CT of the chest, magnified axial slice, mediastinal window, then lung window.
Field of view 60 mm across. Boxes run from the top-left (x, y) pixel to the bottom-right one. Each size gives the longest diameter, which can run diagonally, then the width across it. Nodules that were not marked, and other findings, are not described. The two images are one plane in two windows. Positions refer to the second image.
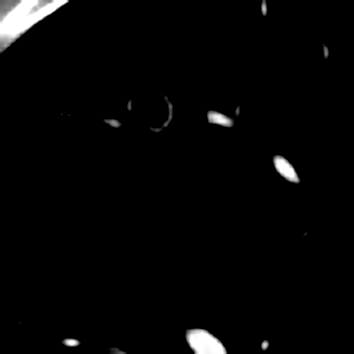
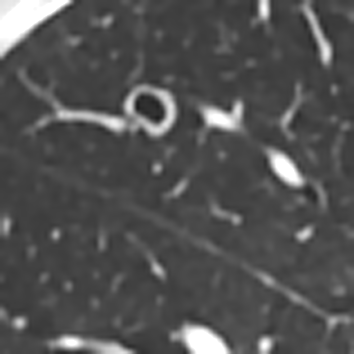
This slice shows a cavitary or cystic lesion of about 1.0 x 0.8 cm in the lung, away from the chest wall. A small air space lies inside it, an air bronchogram or a cavity. Its bounding box is (125, 85) to (178, 138).